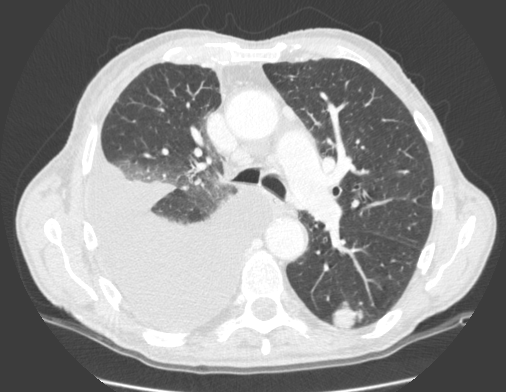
Chest CT, transverse slice, lung window settings.
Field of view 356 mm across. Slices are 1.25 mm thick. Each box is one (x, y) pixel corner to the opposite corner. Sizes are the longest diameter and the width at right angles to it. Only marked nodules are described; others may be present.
Solid mass in the left lung, posteriorly, about 22 x 19 mm. It lies within (332, 301) to (362, 327).